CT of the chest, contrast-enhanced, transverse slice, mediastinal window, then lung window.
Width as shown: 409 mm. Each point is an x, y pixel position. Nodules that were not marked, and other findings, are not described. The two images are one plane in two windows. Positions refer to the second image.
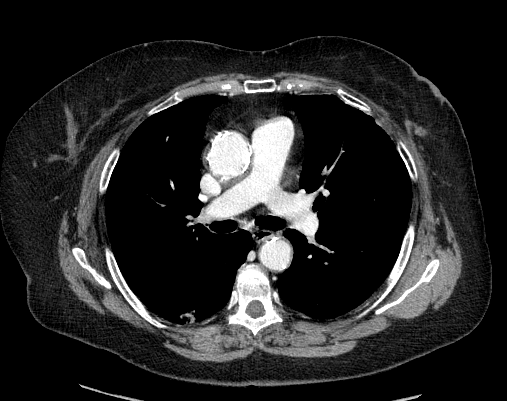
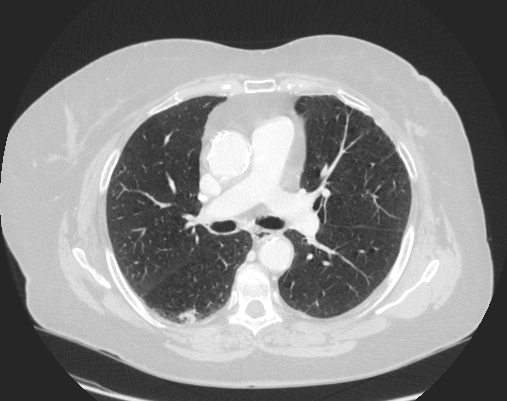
{"findings": "There is a nodule in the right lung, posteriorly, measuring about 2.1 x 1.3 cm.", "position": "It lies at (189, 317).", "impression": "2.1 cm nodule in the right lung."}